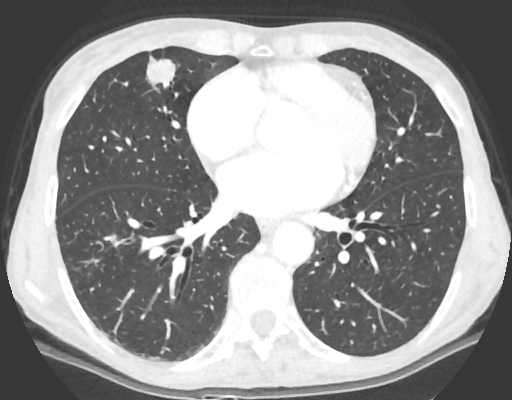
Thoracic CT, contrast-enhanced, an overview slice, then enlarged views.
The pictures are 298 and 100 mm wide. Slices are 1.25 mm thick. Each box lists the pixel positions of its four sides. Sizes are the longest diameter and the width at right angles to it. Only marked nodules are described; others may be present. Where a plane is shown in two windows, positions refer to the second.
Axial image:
This slice shows a solid nodule of about 19 by 16 mm in the right lung, anteriorly, close to the pleura. Position: left=147, top=57, right=174, bottom=86.
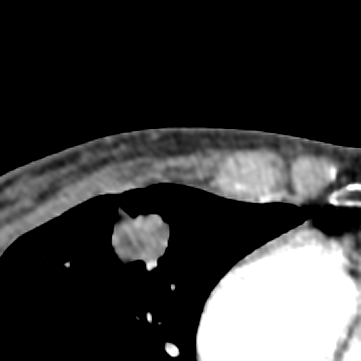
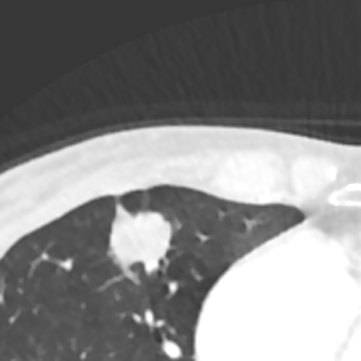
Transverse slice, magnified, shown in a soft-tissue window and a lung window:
A solid nodule is seen in the lung, peripheral; it measures about 19 by 16 mm on this slice. It is of soft-tissue attenuation, about 50 HU. It lies within left=111, top=209, right=169, bottom=270.
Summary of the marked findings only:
Solid nodule in the right lung, up to 19 mm on these images.